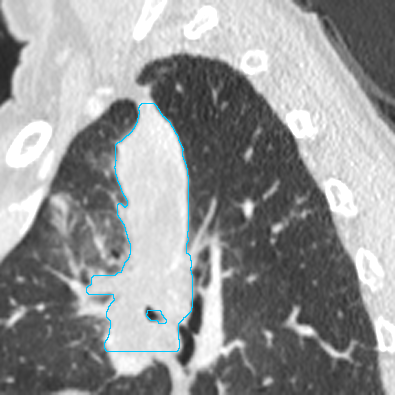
CT of the chest, targeted sagittal reconstruction, lung window (level -500, width 1500 HU).
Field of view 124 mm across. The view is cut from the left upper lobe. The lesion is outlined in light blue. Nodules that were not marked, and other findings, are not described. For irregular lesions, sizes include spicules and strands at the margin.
Irregularly shaped solid mass in the left upper lobe, about 78 x 33 mm.